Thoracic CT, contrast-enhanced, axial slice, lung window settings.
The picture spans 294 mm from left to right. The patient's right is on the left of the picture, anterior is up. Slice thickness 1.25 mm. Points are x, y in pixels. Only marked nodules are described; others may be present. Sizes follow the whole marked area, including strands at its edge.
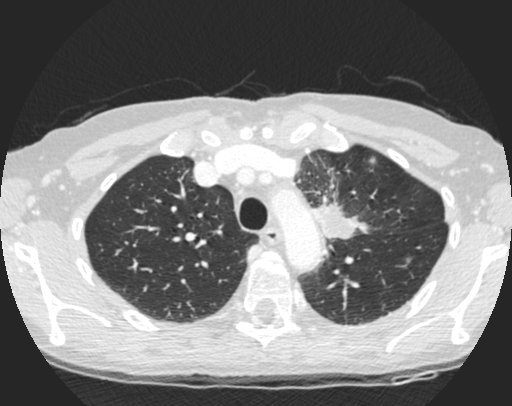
FINDINGS: This slice shows two pulmonary lesions. (1) 33 by 20 mm solid mass in the left upper lobe, at (334, 225). (2) 3 mm pulmonary nodule in the left upper lobe, anterior, at (373, 160).
Conclusion: Two pulmonary lesions in the left lung, the largest 33 mm on this slice.